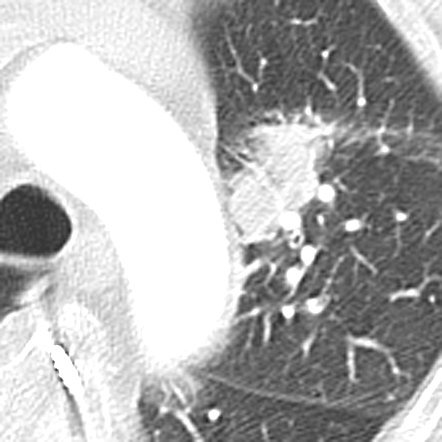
CT of the chest, three magnified axial slices from top to bottom, lung window (level -600, width 1500 HU).
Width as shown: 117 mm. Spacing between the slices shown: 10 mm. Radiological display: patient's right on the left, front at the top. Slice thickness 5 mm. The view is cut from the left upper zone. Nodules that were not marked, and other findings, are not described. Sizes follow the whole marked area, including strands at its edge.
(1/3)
A solid mass is seen in the left upper lung; it measures about 3.6 x 2.3 cm on this slice.
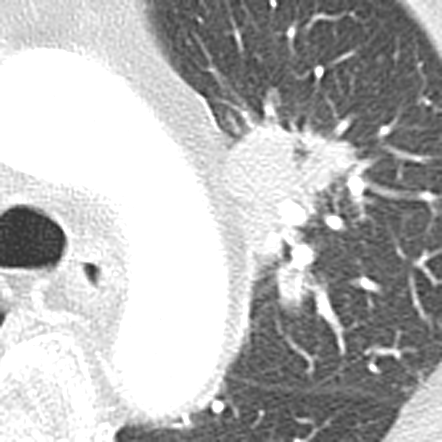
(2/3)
It measures about 3.8 x 2.7 cm on this slice. It is dense throughout, with no ground-glass part.
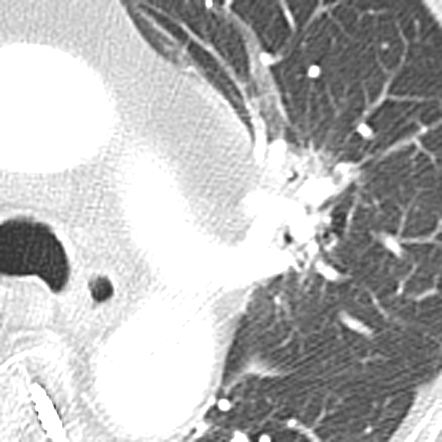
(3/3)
It measures about 1.8 x 1.6 cm on this slice.
Impression: Solid mass in the upper zone of the left lung, up to 3.8 cm on these images.